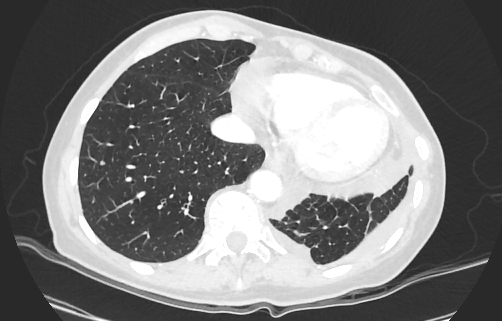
CT of the chest with intravenous contrast, transverse slice at the level of the lower lung zones, lung window.
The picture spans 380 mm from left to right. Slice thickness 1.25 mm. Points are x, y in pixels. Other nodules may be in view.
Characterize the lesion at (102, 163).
Lung nodule in the right lower zone, surrounded by aerated lung, about 0.4 x 0.4 cm.